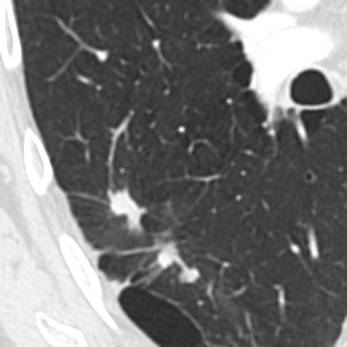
CT of the chest, enlarged axial slice, lung window (level -550, width 1400 HU).
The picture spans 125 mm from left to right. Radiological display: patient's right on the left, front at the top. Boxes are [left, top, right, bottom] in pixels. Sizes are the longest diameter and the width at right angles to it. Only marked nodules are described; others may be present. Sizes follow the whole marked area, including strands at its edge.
At least three nodules are seen on this slice. (1) 18 x 10 mm cluster of touching nodules or irregular nodule, within [109, 189, 146, 230]. (2) 11 x 7 mm solid nodule, within [160, 241, 179, 268]. (3) Solid nodule, 8 x 5 mm, within [178, 269, 199, 281].